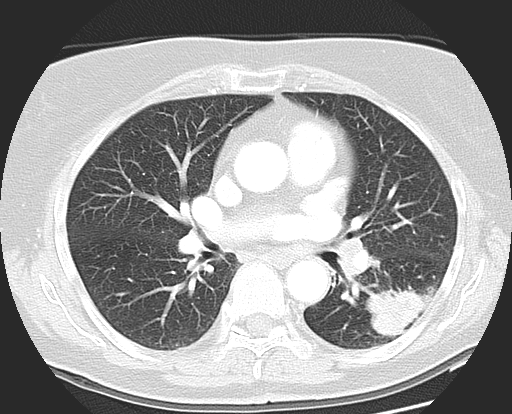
CT of the chest, axial image, lung window (level -550, width 1400 HU).
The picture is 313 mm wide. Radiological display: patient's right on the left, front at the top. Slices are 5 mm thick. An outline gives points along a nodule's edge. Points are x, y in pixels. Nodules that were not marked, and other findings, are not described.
This slice shows a solid mass of about 4.0 x 2.8 cm in the mid zone of the left lung, posteriorly, abutting the pleura. It is of uniform soft-tissue density and hides the vessels within it. Its outline runs through 369,298 366,301 366,307 364,307 367,310 372,325 374,326 374,330 380,334 401,335 429,305 429,298 425,295 404,290 386,291.